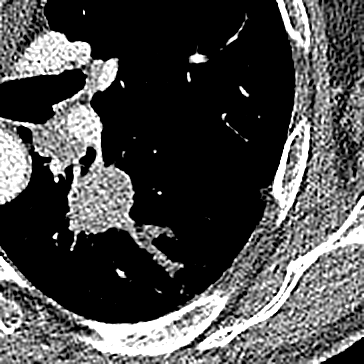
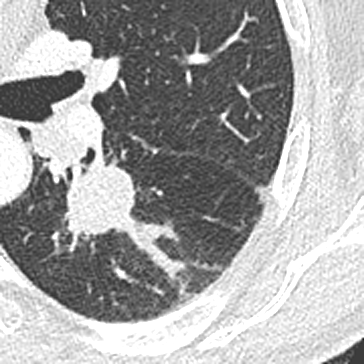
Thoracic CT, targeted axial slice, mediastinal window, then lung window.
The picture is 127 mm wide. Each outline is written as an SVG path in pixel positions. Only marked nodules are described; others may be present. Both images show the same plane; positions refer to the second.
Description: Solid nodule in the lung, about 28 x 24 mm. On the soft-tissue window it remains visible, about 80 HU. Its edge follows M104 164H97L85 176L79 178L67 198V225L79 232L95 236L107 230L124 229L128 225L134 203V186L130 176L124 170Z.
Summary: 28 mm solid nodule in the lung.